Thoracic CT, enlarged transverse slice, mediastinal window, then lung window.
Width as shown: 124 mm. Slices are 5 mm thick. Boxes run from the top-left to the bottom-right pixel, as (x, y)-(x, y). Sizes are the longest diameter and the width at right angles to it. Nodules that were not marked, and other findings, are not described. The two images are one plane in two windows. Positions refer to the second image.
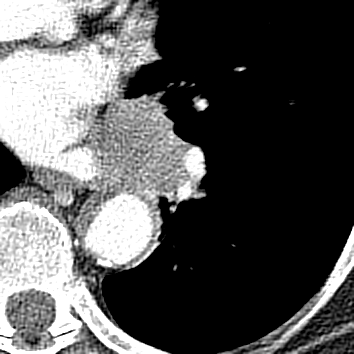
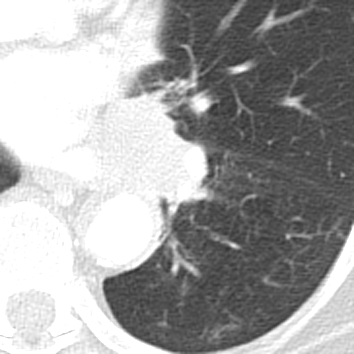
FINDINGS: There is a solid mass in the lung, measuring about 42 x 38 mm. It is of uniform soft-tissue density and hides the vessels within it. On the soft-tissue window it remains visible, about 80 HU. Position: (91, 91)-(193, 195).
Summary: 42 mm solid mass in the lung.